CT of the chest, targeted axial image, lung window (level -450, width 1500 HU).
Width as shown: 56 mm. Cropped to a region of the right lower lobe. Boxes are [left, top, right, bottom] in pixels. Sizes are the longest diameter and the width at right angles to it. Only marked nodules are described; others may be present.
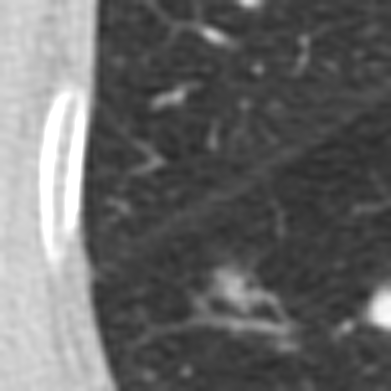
Part-solid nodule in the right lower lobe, about 0.7 x 0.5 cm. Its bounding box is [221, 269, 261, 308].